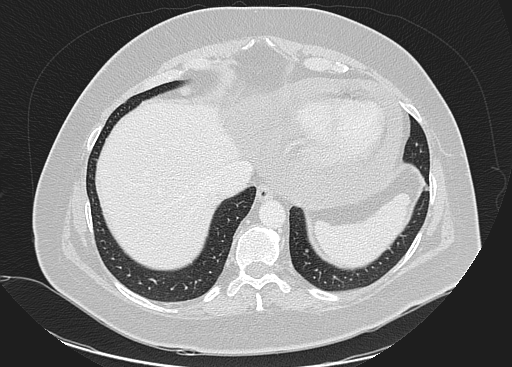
CT of the chest with intravenous contrast, axial slice, lung window settings.
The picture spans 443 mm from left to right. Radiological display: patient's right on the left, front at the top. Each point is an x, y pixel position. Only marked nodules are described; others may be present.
Findings: A nodule is seen in the left lower zone, posteriorly; it measures about 4 mm on this slice. Position: (307, 250).